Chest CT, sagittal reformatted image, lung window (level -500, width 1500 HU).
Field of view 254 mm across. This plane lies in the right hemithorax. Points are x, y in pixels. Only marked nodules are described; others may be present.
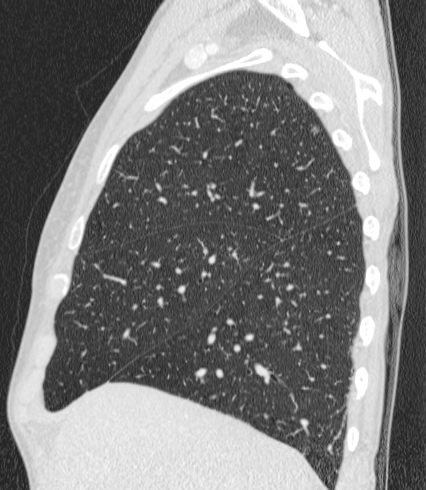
FINDINGS: This plane shows a pulmonary nodule of about 0.5 x 0.4 cm in the upper zone of the right lung, posteriorly. Position: (315, 129).
Summary: Pulmonary nodule in the upper zone of the right lung, 0.5 cm in average diameter.